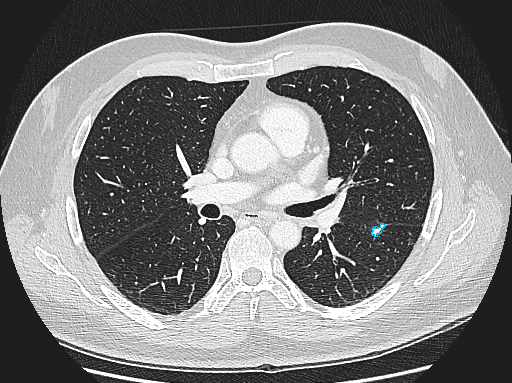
Thoracic CT, axial slice through the mid lungs, lung window.
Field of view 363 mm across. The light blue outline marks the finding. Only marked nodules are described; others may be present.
- Findings: An irregularly shaped solid nodule is seen in the mid zone of the left lung, surrounded by aerated lung; it measures about 10 x 5 mm on this slice.